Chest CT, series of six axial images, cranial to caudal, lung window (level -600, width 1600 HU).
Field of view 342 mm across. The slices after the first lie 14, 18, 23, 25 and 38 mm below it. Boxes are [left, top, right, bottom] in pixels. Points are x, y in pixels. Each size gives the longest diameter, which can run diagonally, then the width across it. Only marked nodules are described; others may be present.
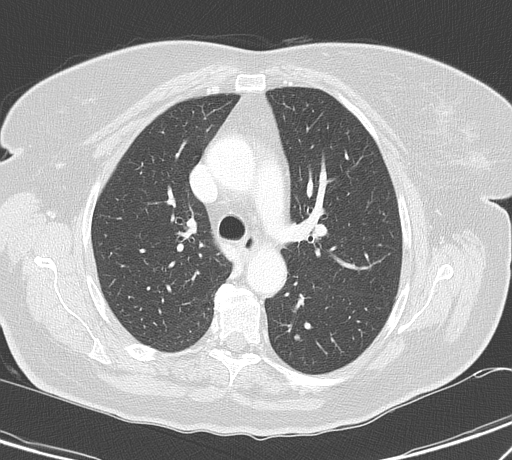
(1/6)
There is a nodule in the upper zone of the left lung, posterior, away from the chest wall, measuring about 5 mm. Its bounding box is [294, 335, 300, 341].
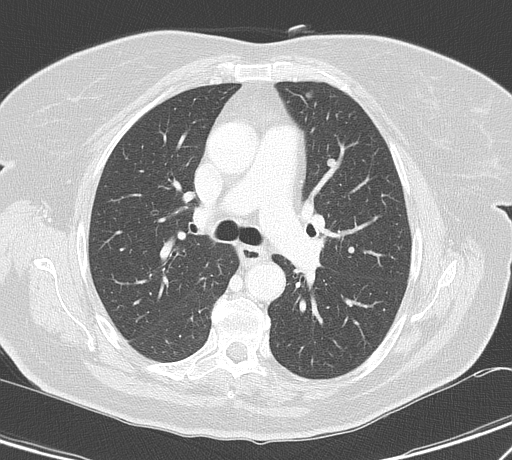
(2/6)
Three nodules are seen on this slice. (1) 5 mm nodule in the left lung, anteriorly, within [306, 93, 312, 99]. (2) Nodule, 7 x 5 mm, in the left lung, anterior, surrounded by aerated lung, within [327, 158, 335, 167]. (3) Nodule, 6 mm, in the left lung, surrounded by aerated lung, within [348, 246, 354, 253].
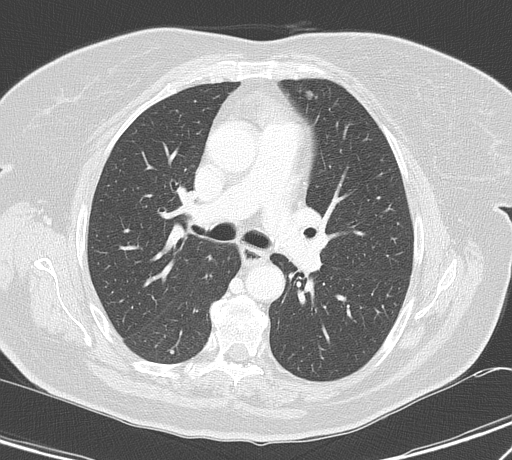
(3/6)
Nodule in the left lung, anteriorly, subpleural, about 6 mm. Its bounding box is [306, 91, 313, 99].
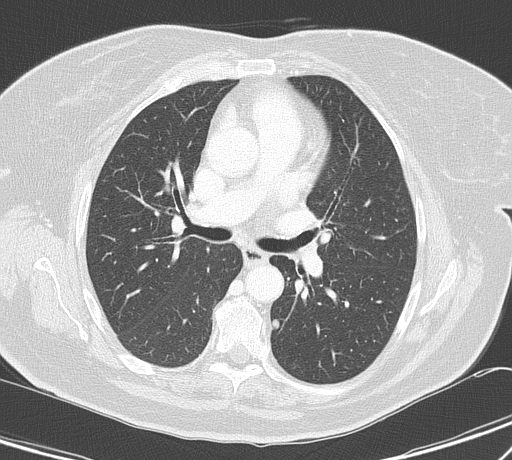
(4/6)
A nodule is seen in the left mid lung, posterior; it measures about 7 x 5 mm on this slice. It lies within [274, 320, 280, 330].
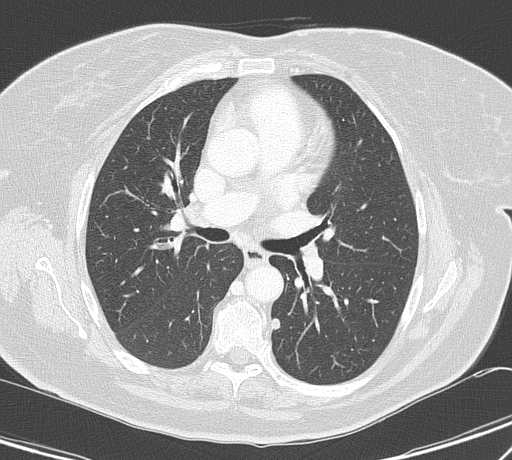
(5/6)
There is a nodule in the left mid zone, posteriorly, abutting the mediastinal or hilar structures, measuring about 8 x 6 mm. Its bounding box is [272, 319, 280, 330].
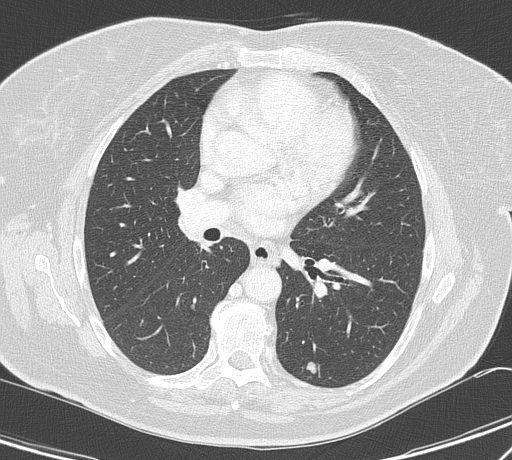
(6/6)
Two nodules are seen on this slice. (1) Nodule, 4 mm, in the right mid zone, posterior, at (193, 307). (2) Solid nodule, 8 mm, in the left lung, posterior, within [307, 363, 317, 374].
Summary: Multiple pulmonary nodules in both lungs.